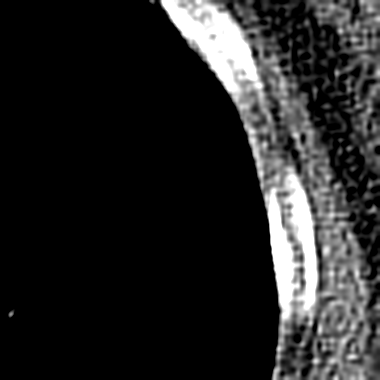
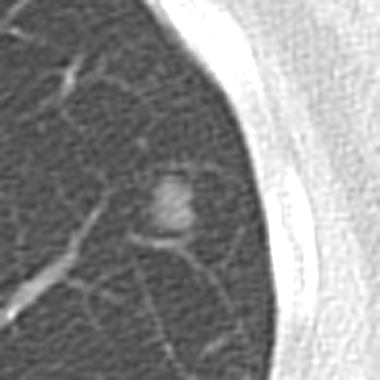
CT of the lungs, enlarged axial image, shown in a soft-tissue window and a lung window.
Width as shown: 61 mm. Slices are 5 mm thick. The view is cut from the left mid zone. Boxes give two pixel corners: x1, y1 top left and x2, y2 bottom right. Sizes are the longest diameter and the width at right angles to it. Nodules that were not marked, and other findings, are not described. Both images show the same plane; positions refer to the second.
Findings: Pulmonary nodule in the mid zone of the left lung, subpleural, about 1.0 x 0.8 cm. It lies about 10 mm from the chest wall pleura. Its bounding box is x1=155 y1=175 x2=198 y2=233.
Conclusion: 1.0 cm pulmonary nodule in the left mid zone.